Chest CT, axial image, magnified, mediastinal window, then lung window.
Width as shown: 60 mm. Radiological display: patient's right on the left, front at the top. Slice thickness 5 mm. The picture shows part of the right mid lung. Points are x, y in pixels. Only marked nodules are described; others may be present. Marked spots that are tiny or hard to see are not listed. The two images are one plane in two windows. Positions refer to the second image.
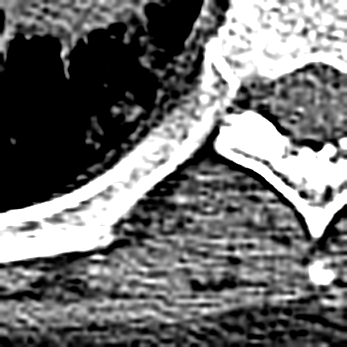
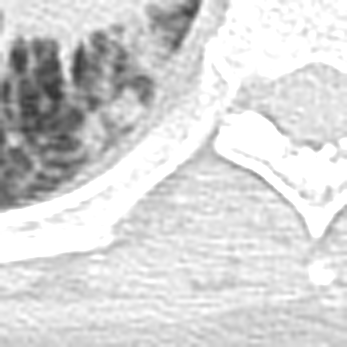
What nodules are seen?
At least three nodules are seen on this slice. (1) Pulmonary nodule, 0.3 x 0.3 cm, in the right lung, peripheral, at (16, 142). (2) 0.7 x 0.4 cm solid pulmonary nodule in the right mid zone, at (95, 132). (3) 0.7 x 0.6 cm lesion in the right lung, at (133, 109).